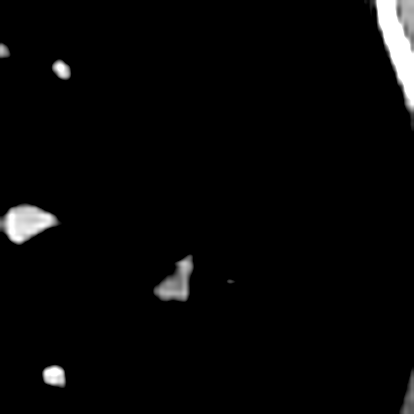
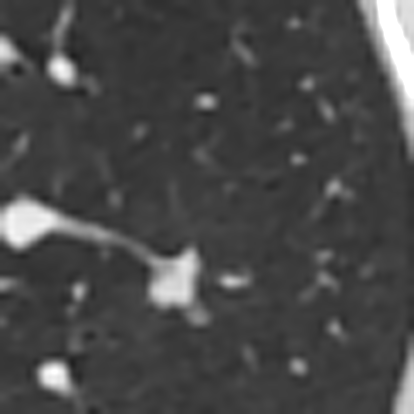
CT of the lungs, one nodule in several planes.
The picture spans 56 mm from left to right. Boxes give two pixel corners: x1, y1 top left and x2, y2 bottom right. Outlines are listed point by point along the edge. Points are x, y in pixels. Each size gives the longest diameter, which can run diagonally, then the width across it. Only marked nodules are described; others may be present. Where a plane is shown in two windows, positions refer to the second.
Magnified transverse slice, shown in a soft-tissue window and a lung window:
Solid nodule in the lung, away from the chest wall, about 9 x 6 mm. Its edge follows 201,253 177,260 150,288 150,301 167,311 194,310 203,297.
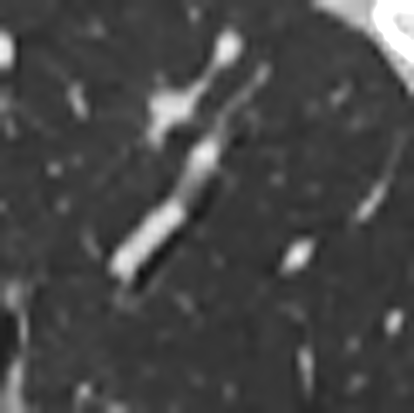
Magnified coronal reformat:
This plane shows two pulmonary nodules. (1) 7 x 5 mm solid nodule, outline 153,105 167,127 178,127 197,113 201,97 161,92. (2) Nodule, 5 x 3 mm, within x1=219 y1=28 x2=243 y2=63.
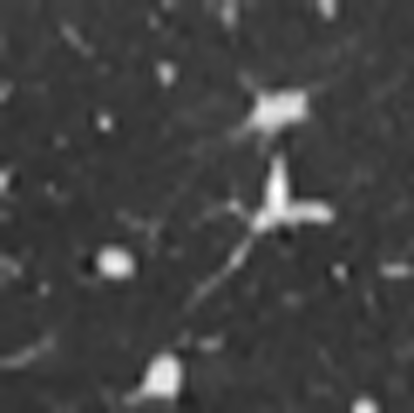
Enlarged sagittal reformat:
A solid nodule is seen in the lung; it measures about 8 x 5 mm on this plane. Its edge follows 256,123 288,126 308,109 308,94 268,93.
IMPRESSION: Two nodules are seen on these slices.